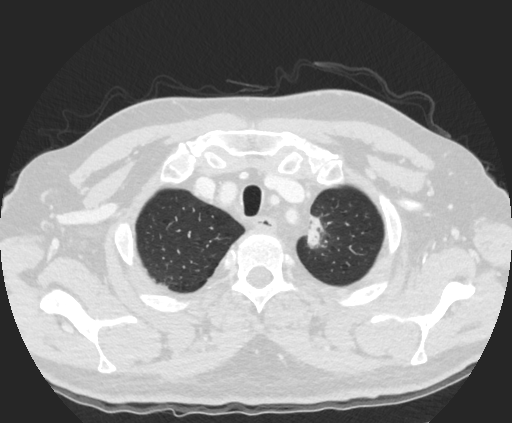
Chest CT, contrast-enhanced, series of six axial images, cranial to caudal, lung window.
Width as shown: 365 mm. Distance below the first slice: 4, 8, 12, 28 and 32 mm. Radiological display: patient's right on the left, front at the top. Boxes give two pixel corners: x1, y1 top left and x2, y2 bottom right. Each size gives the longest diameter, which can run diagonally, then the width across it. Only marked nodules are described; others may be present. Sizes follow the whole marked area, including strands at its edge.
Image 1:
Solid mass in the left upper lobe, about 20 x 8 mm. It lies within x1=308 y1=218 x2=320 y2=245.
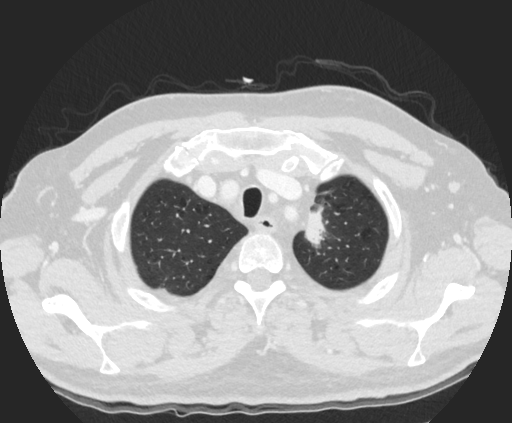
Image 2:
About 24 x 12 mm here. Position: x1=307 y1=210 x2=323 y2=243.
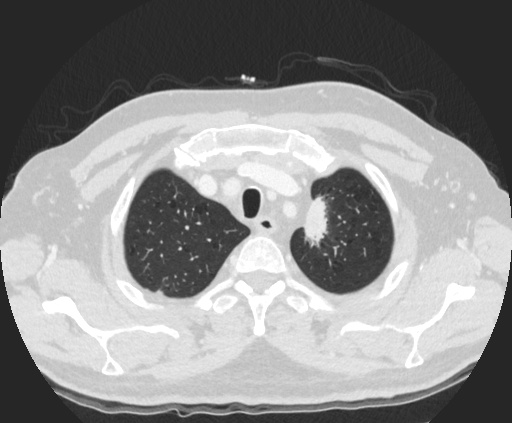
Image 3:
The mass measures about 31 x 16 mm here. It lies within x1=303 y1=198 x2=326 y2=241.
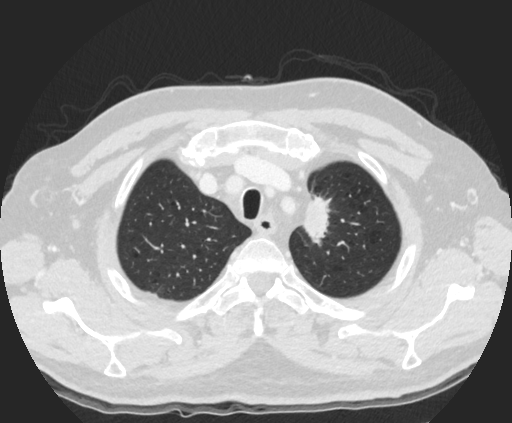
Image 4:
The mass measures about 32 x 16 mm here. It is dense throughout, with no ground-glass part. Its bounding box is x1=305 y1=198 x2=327 y2=242.
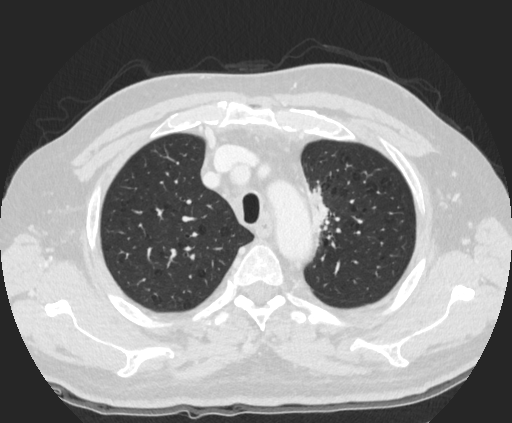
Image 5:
It measures about 29 x 12 mm on this slice. Location on the image: x1=310 y1=191 x2=327 y2=231.
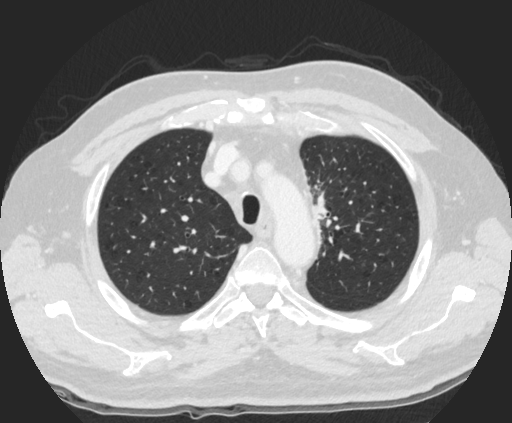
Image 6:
At this level it is about 16 x 10 mm. It lies within x1=313 y1=197 x2=326 y2=218.
Impression: Solid mass in the left upper lobe, up to 32 mm on these images.